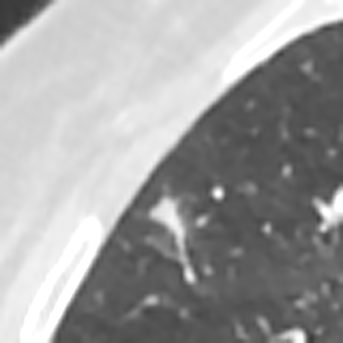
Chest CT, axial slice, magnified, lung window.
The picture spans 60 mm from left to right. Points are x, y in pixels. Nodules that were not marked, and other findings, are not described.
FINDINGS: This slice shows a solid nodule of about 9 by 5 mm in the lung. It lies at (166, 213).